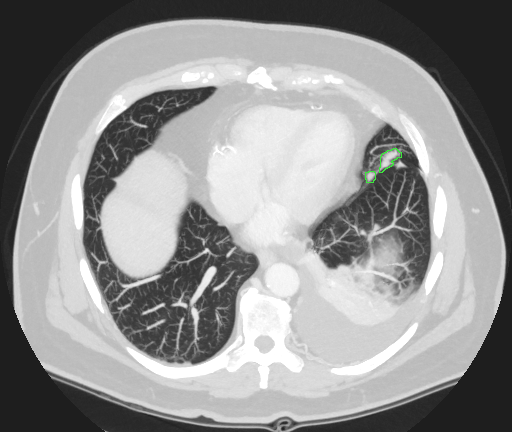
Chest CT with intravenous contrast, axial maximum intensity projection, 9 mm slab, lung window (level -450, width 1500 HU).
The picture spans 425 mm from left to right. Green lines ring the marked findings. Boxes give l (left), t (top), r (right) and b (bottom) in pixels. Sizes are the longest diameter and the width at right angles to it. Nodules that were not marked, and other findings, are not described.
Description: Two nodules are seen on this projection. (1) 9 mm solid nodule in the basal zone of the left lung, within l=366, t=172, r=374, b=181. (2) Solid nodule, 23 by 11 mm, in the left basal lung, anterior, within l=380, t=149, r=400, b=171.
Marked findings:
Two pulmonary nodules in the left lung, the largest 23 mm on this projection.